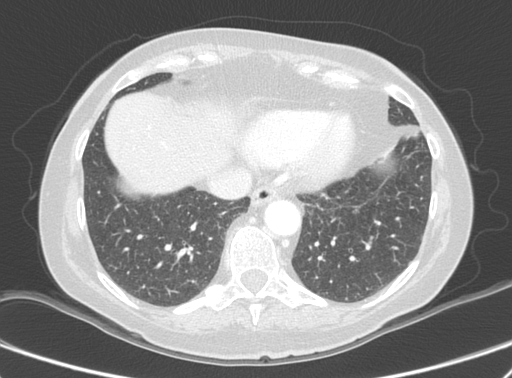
CT of the chest, contrast-enhanced, axial slice through the lower lungs, lung window (level -600, width 1600 HU).
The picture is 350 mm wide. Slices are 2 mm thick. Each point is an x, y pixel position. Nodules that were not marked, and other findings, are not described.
A lung nodule is seen in the left lower lung; it measures about 4 mm on this slice. It lies at (370, 243).